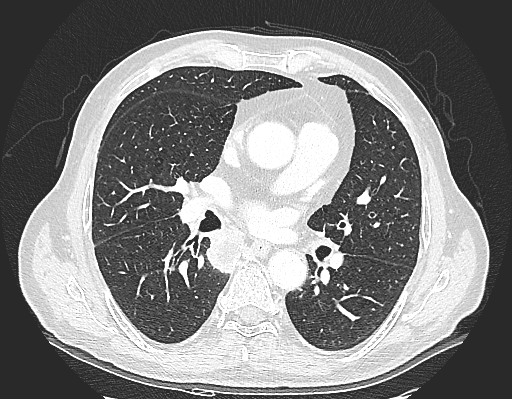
CT of the chest, axial image through the mid lungs, lung window settings.
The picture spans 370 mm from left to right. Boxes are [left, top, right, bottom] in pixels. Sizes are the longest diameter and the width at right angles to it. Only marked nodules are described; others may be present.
{"findings": "A solid mass is seen in the right mid zone, abutting the mediastinal or hilar structures; it measures about 32 by 26 mm on this slice.", "position": "Its bounding box is [206, 231, 243, 274].", "impression": "32 mm solid mass in the right mid lung."}